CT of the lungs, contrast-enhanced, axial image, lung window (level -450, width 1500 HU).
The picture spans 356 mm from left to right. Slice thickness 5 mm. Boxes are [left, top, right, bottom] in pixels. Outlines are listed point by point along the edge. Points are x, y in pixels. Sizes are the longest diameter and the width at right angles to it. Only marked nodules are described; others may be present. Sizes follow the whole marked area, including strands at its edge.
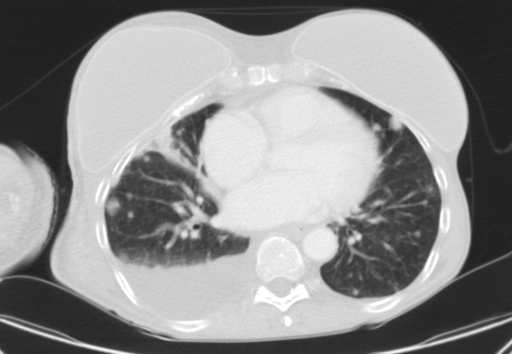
FINDINGS: This slice shows at least ten lesions. (1) 14 x 11 mm nodule in the lower zone of the right lung, in contact with the chest wall pleura, within [106, 197, 119, 216]. (2) 6 mm nodule in the right lower zone, away from the chest wall, within [127, 211, 133, 218]. (3) Group of merging nodules or irregular mass, 43 x 30 mm, in the right lower lung, anterior, outline 136,154 144,163 148,159 145,153 148,151 156,151 166,160 180,165 194,174 191,165 173,146 172,126. (4) Nodule, 4 mm, in the left lung, posterior, at (350, 275). (5) 4 mm nodule in the left lung, posteriorly, against the costal pleura, at (356, 292). (6) Nodule, 7 x 5 mm, in the left lower lung, anteriorly, within [373, 124, 383, 130]. (7) 12 x 9 mm nodule in the lower zone of the left lung, anteriorly, abutting the pleura, within [388, 118, 402, 132]. (8) 9 x 5 mm nodule in the lower zone of the left lung, within [410, 229, 420, 238]. (9) Nodule, 5 x 3 mm, in the lower zone of the left lung, peripheral, at (424, 202). (10) 6 mm nodule in the left lung, within [427, 186, 433, 194].
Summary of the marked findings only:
Multiple pulmonary lesions in both lungs, up to 43 mm here.